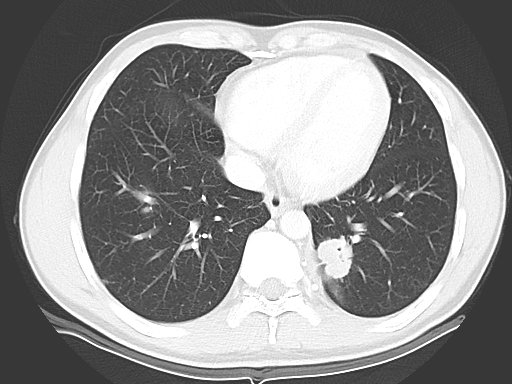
Thoracic CT, contrast-enhanced, whole-chest slice followed by magnified views.
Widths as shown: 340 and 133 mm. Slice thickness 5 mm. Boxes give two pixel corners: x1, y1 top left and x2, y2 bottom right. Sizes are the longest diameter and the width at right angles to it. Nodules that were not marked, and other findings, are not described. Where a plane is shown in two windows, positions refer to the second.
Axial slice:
Solid pulmonary nodule in the left lower zone, posteriorly, about 28 x 25 mm. Location on the image: x1=319 y1=239 x2=353 y2=278.
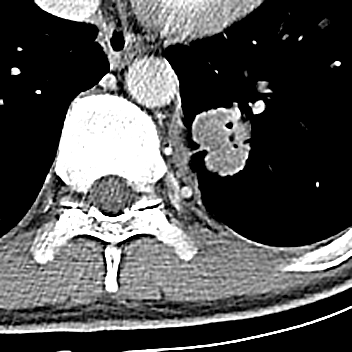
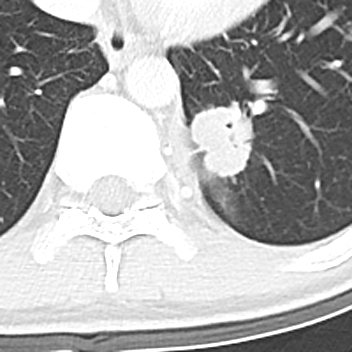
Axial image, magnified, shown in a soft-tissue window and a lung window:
This slice shows a solid pulmonary nodule of about 28 x 25 mm in the left lower zone. On the soft-tissue window it remains visible, about 60 HU. Position: x1=194 y1=107 x2=254 y2=177.
Impression: Solid pulmonary nodule in the left lower zone, up to 28 mm on these images.